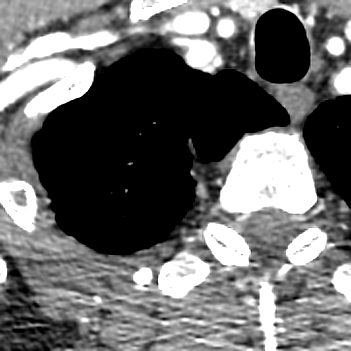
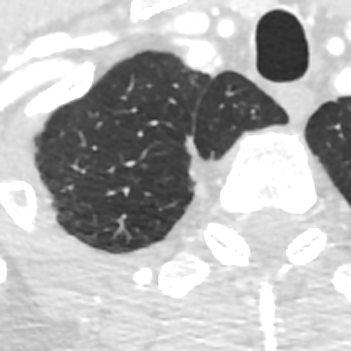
CT of the lungs, magnified transverse slice, shown in a soft-tissue window and a lung window.
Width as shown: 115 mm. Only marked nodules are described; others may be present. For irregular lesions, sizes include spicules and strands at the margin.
- Findings: A lesion is seen in the lung, against the mediastinum or hilum; it measures about 23 by 12 mm on this slice.
- Impression: 23 mm lesion in the lung.